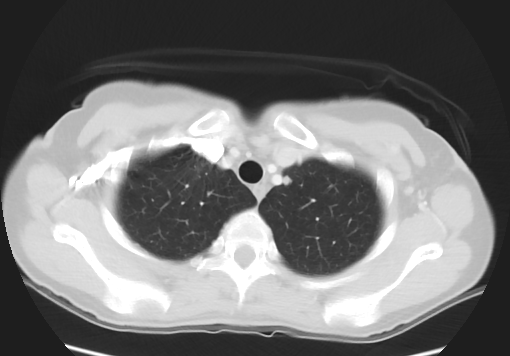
CT of the lungs, seven axial slices from top to bottom, lung window settings.
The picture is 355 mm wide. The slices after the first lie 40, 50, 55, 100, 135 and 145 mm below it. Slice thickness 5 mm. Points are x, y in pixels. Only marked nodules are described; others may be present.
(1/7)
A nodule is seen in the left upper lung, anteriorly; it measures about 5 mm on this slice. Position: (286, 180).
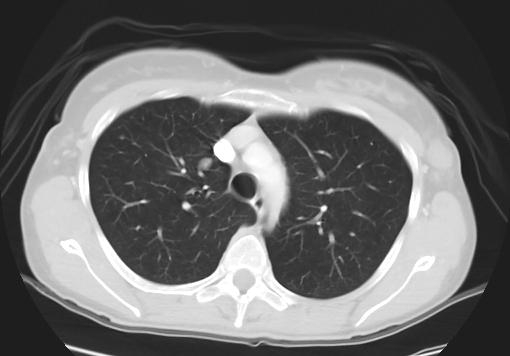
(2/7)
There is an ovoid nodule in the right upper lung, measuring about 12 by 9 mm. Position: (205, 164).
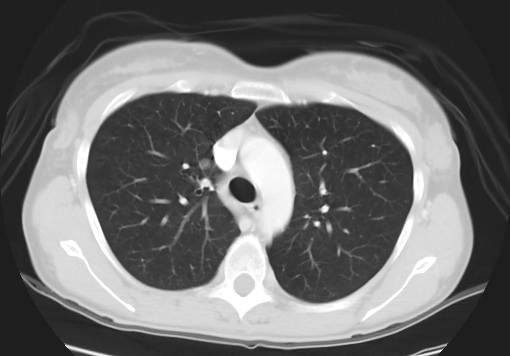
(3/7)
There is a nodule in the right upper lung, measuring about 8 mm. Location on the image: (206, 164).
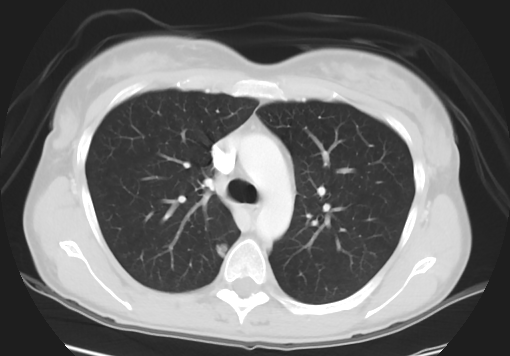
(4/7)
There is a solid nodule in the right lung, posteriorly, measuring about 10 by 8 mm. It lies at (222, 249).
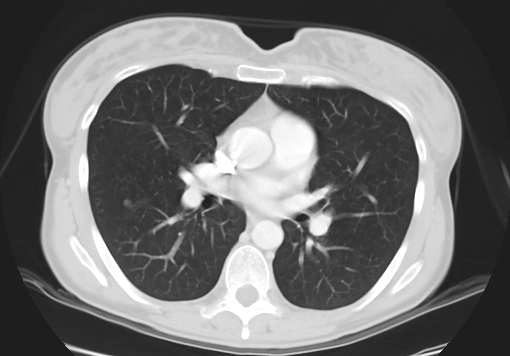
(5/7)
A nodule is seen in the mid zone of the right lung; it measures about 5 mm on this slice. Position: (127, 203).
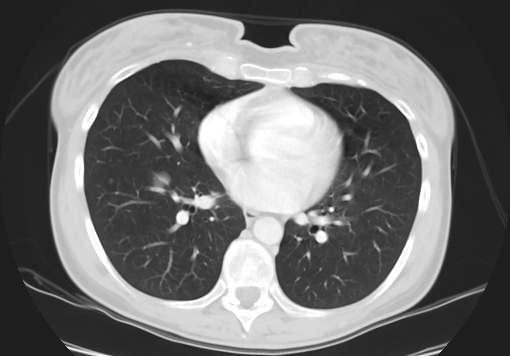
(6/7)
A solid nodule is seen in the right lower lung; it measures about 13 by 10 mm on this slice. It lies at (162, 179).
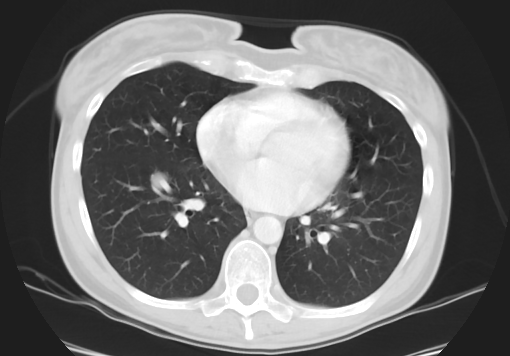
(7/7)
There is a solid nodule in the right lower zone, measuring about 13 by 13 mm. Position: (159, 180).
Conclusion: Multiple pulmonary nodules in both lungs.